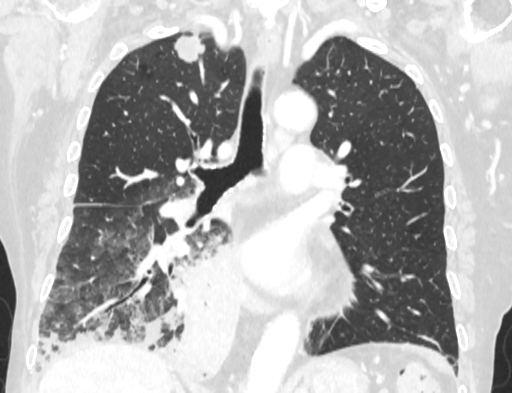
CT of the lungs, coronal reformat, lung window.
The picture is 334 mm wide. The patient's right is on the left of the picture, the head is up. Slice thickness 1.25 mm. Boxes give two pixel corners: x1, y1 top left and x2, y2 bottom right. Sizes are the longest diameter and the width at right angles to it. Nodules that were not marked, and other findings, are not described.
This plane shows a solid nodule of about 20 x 19 mm in the right lung. Its bounding box is x1=176 y1=35 x2=205 y2=62.